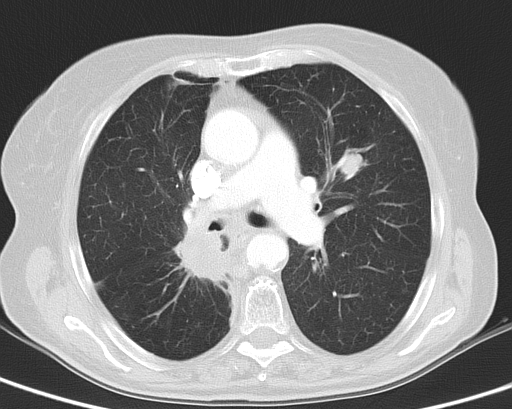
Thoracic CT, contrast-enhanced, axial slice, lung window (level -500, width 1500 HU).
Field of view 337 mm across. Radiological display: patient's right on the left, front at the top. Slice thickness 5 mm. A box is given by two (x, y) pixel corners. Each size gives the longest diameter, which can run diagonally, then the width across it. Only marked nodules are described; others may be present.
On this image: Solid lung nodule in the left lung, surrounded by aerated lung, about 17 by 13 mm. It is dense throughout, with no ground-glass part. Position: (341, 154)-(362, 174).